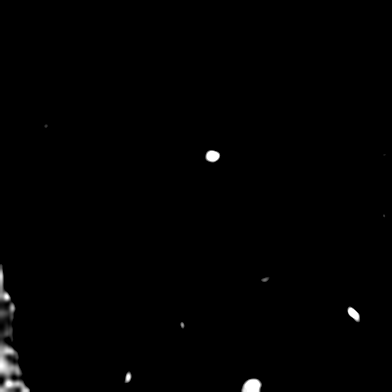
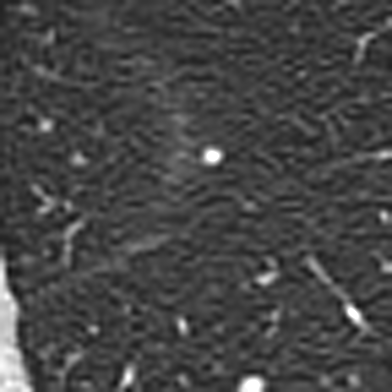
CT of the lungs, enlarged axial image, mediastinal window, then lung window.
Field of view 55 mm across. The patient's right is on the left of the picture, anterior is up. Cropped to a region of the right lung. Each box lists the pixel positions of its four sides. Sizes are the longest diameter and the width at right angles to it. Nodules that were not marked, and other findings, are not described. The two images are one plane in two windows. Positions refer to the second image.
Findings: Nodule in the right lung, away from the chest wall, about 3 mm. Position: left=203, top=147, right=225, bottom=168.
IMPRESSION: Right lung: nodule, 3 mm.